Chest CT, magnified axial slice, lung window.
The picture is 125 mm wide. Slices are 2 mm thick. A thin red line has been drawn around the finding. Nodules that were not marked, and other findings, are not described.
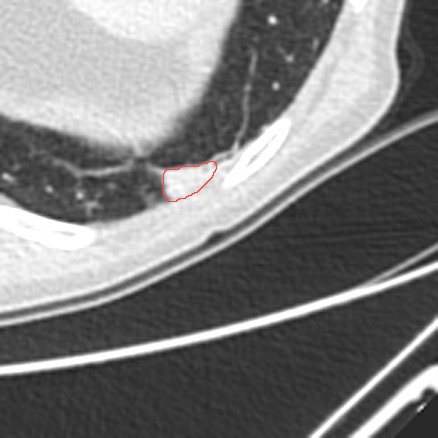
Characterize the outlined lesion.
A solid nodule is seen in the lung, in contact with the chest wall pleura; it measures about 17 x 9 mm on this slice.